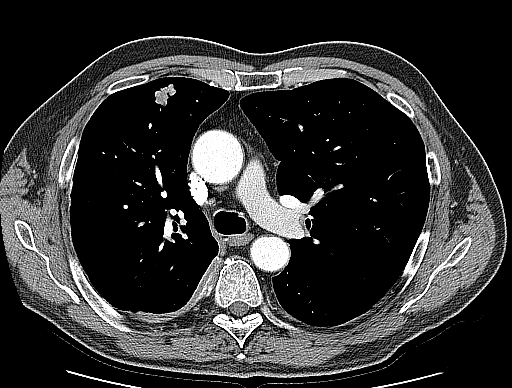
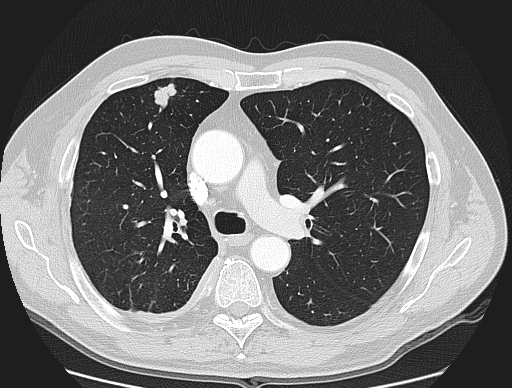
CT of the lungs, axial slice, mediastinal window, then lung window.
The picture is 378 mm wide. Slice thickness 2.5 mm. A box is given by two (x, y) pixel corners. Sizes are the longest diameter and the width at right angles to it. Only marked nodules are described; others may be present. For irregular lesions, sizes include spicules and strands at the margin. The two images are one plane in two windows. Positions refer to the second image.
There is an irregularly shaped solid nodule in the right lung, anteriorly, close to the pleura, measuring about 21 by 16 mm. It is of uniform soft-tissue density and hides the vessels within it. On the soft-tissue window it remains visible, about 50 HU. It lies within (154, 83)-(177, 109).